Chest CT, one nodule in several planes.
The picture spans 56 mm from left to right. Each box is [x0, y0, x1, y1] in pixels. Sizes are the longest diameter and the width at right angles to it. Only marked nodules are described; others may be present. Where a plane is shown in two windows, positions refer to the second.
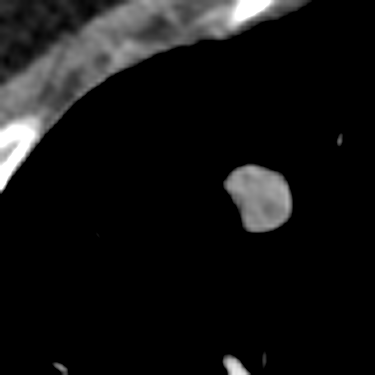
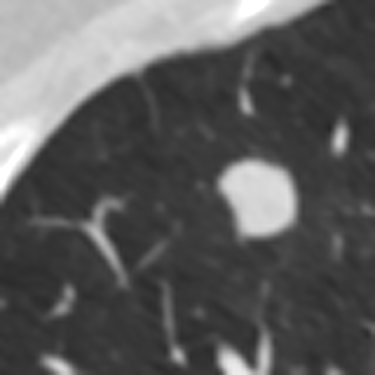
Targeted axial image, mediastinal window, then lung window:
Solid nodule in the lung, surrounded by aerated lung, about 1.2 x 1.0 cm. On the soft-tissue window it remains visible, about 50 HU. Its bounding box is [230, 164, 294, 238].
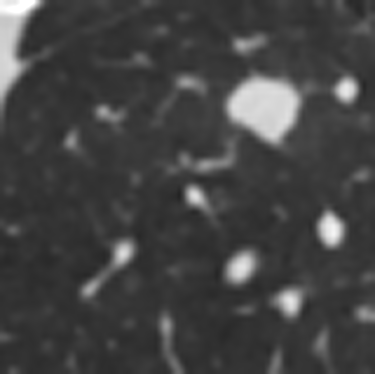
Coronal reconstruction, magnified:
There is a solid nodule in the lung, measuring about 1.0 x 1.0 cm. Its bounding box is [233, 80, 297, 139].
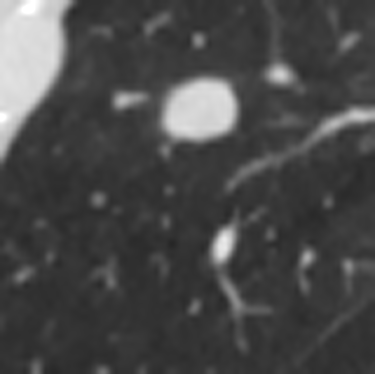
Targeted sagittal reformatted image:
Solid nodule in the lung, about 1.1 x 0.9 cm. Position: [169, 80, 238, 139].
Conclusion: Solid nodule in the lung, up to 1.2 cm on these images.